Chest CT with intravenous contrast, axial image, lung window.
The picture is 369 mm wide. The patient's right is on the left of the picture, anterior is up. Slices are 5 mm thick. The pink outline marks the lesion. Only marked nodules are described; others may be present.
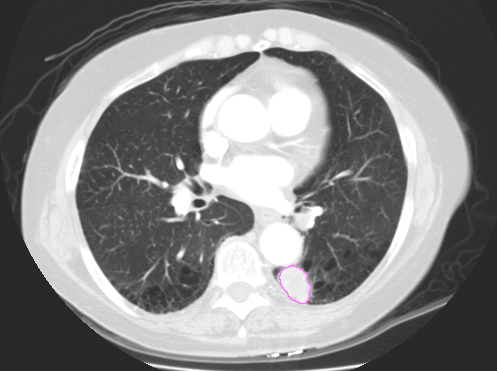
On this image: Oval solid nodule in the left mid zone, posteriorly, about 2.9 x 2.0 cm. It is dense throughout, with no ground-glass part.
IMPRESSION: 2.9 cm solid nodule in the mid zone of the left lung.